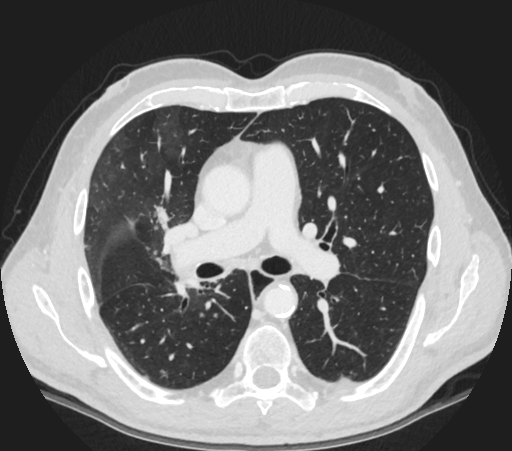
CT of the lungs, contrast-enhanced, transverse slice through the mid lungs, lung window (level -450, width 1500 HU).
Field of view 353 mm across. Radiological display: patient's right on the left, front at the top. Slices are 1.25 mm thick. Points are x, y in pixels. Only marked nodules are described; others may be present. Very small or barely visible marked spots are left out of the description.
- Findings: This slice shows at least two nodules. (1) Nodule, 3 mm, in the mid zone of the right lung, posterior, at (201, 315). (2) 3 mm nodule in the right mid lung, posterior, away from the chest wall, at (215, 316).